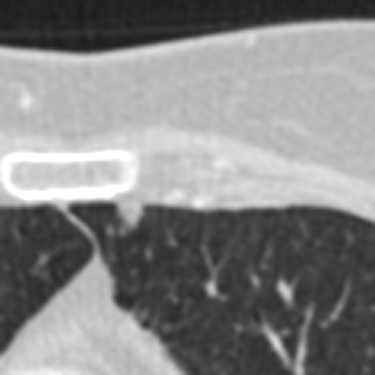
Chest CT, three enlarged axial slices from top to bottom, lung window settings.
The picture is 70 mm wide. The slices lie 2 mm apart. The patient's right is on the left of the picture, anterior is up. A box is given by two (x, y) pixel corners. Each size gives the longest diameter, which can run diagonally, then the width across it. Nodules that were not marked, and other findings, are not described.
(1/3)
There is a solid lesion in the lung, measuring about 0.5 x 0.4 cm. It lies within (122, 205)-(143, 227).
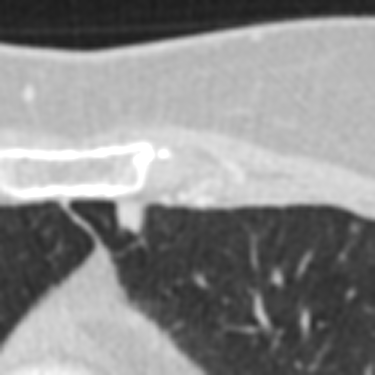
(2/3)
Solid lesion in the lung, about 0.6 x 0.5 cm. It is dense throughout, with no ground-glass part. Position: (122, 202)-(143, 232).
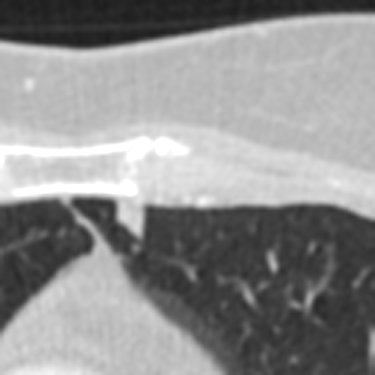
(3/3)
There is a solid lesion in the lung, measuring about 0.7 x 0.4 cm. Its bounding box is (119, 205)-(140, 235).
Conclusion: Solid lesion in the lung, up to 0.7 cm on these images.